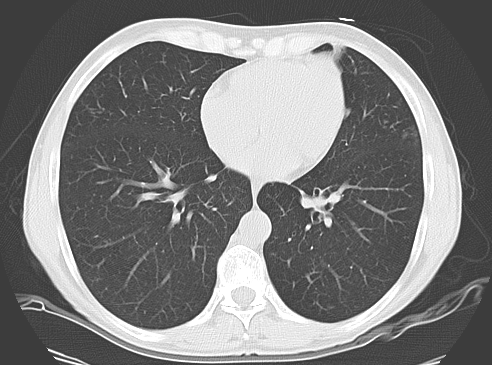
Chest CT, non-contrast, transverse slice, lung window settings.
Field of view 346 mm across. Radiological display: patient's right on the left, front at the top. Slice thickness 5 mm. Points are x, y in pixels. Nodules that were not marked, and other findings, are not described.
{"findings": "An oval nodule is seen in the lower zone of the left lung, peripheral; it measures about 7 x 4 mm on this slice.", "appearance": "Distance to the pleura is about 6 mm.", "position": "It lies at (406, 134).", "impression": "Nodule in the left lower zone, 6 mm in average diameter."}